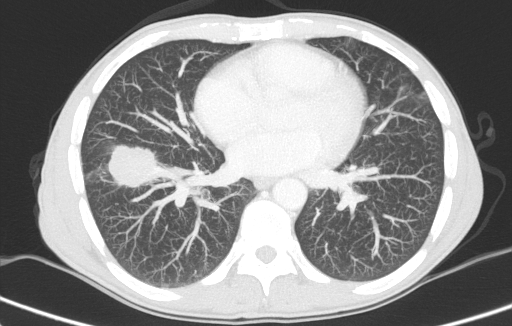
CT of the chest with intravenous contrast, axial MIP over 12 mm, lung window settings.
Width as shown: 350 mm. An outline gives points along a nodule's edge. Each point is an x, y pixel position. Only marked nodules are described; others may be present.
- Findings: A solid lung mass is seen in the right lung; it measures about 3.9 x 3.1 cm on this projection.
- Position: Its outline runs through 107,162 107,172 119,187 139,187 156,179 163,172 155,152 138,145 129,147 115,144.
- Impression: 3.9 cm solid lung mass in the right lung.